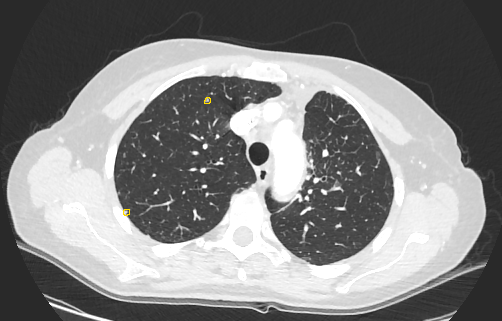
Thoracic CT with intravenous contrast, axial slice, lung window.
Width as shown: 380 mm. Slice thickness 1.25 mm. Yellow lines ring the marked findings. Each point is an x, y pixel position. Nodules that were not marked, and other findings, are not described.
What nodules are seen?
There are two pulmonary nodules on this slice. (1) Nodule, 4 mm, in the right upper zone, posteriorly, in contact with the chest wall pleura, at (126, 212). (2) 4 mm nodule in the upper zone of the right lung, anteriorly, surrounded by aerated lung, at (207, 100).